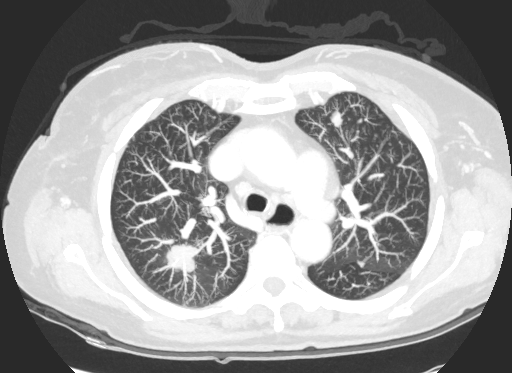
Thoracic CT, 10 mm axial MIP, lung window (level -550, width 1400 HU).
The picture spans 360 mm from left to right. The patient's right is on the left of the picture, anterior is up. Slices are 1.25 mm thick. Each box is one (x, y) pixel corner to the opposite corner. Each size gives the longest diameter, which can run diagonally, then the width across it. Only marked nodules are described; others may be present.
Findings: Two nodules are seen on this projection. (1) 26 x 24 mm solid lung nodule in the right lung, posterior, within (167, 244) to (200, 272). (2) Solid lung nodule, 12 x 9 mm, in the left upper lobe, anteriorly, within (331, 111) to (343, 128).
IMPRESSION: Two pulmonary nodules, one in each lung, the largest 26 mm on this projection.